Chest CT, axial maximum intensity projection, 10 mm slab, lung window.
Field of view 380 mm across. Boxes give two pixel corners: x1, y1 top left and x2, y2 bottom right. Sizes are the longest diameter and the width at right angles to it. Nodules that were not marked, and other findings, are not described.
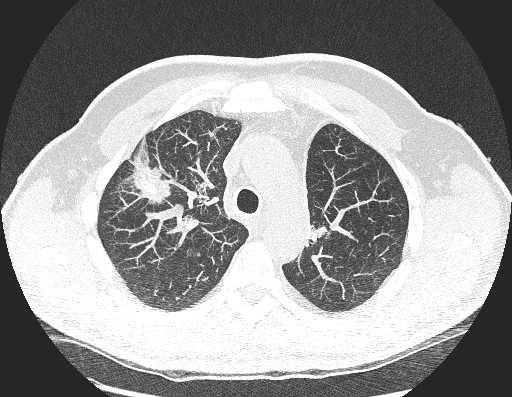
There is a solid nodule in the right upper lobe, measuring about 3.1 x 2.6 cm. Location on the image: x1=134 y1=165 x2=172 y2=204.